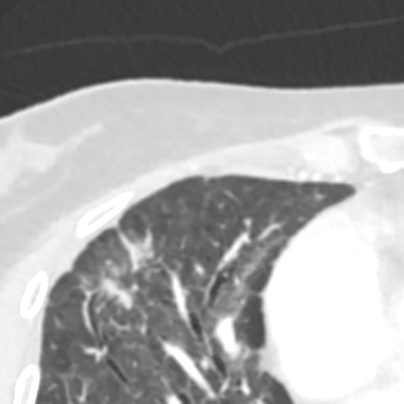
Thoracic CT, five magnified axial slices from top to bottom, lung window.
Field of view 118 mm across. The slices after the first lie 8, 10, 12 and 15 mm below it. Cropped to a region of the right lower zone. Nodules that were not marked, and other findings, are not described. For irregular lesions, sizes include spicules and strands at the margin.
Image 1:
There is a solid lung nodule in the lower zone of the right lung, measuring about 10 x 10 mm. This slice passes near its upper edge.
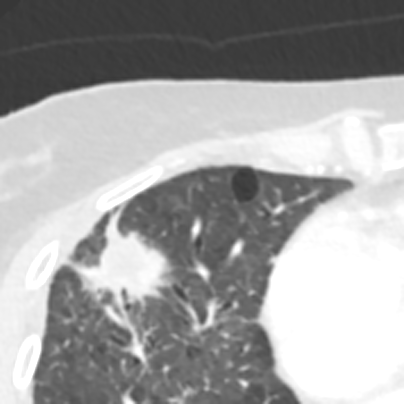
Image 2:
An irregularly shaped solid lung nodule is seen in the right lower zone; it measures about 26 x 25 mm on this slice. It is dense throughout, with no ground-glass part.
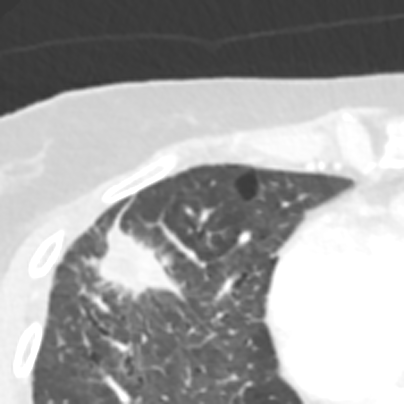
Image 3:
Lobulated or irregular solid lung nodule in the right lower lung, about 27 x 18 mm.
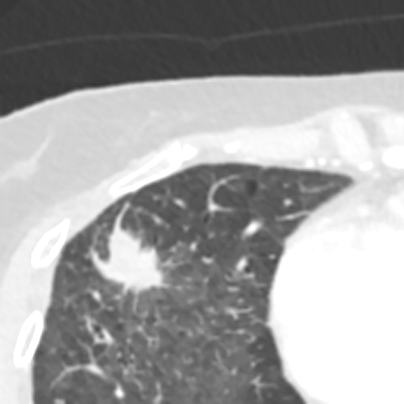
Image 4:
Solid lung nodule in the right lower lung, about 22 x 16 mm.
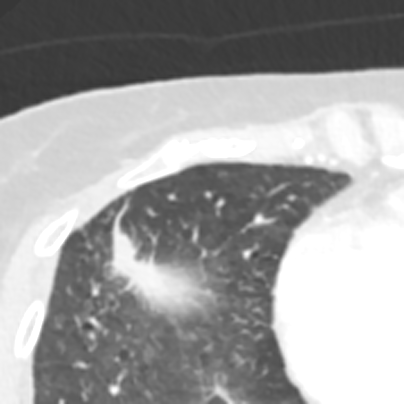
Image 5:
A solid lung nodule is seen in the lower zone of the right lung; it measures about 16 x 8 mm on this slice. This slice passes near its lower edge.
Impression: Solid lung nodule in the right lower zone. It is 26 x 25 mm at its widest and spans 19 mm craniocaudally.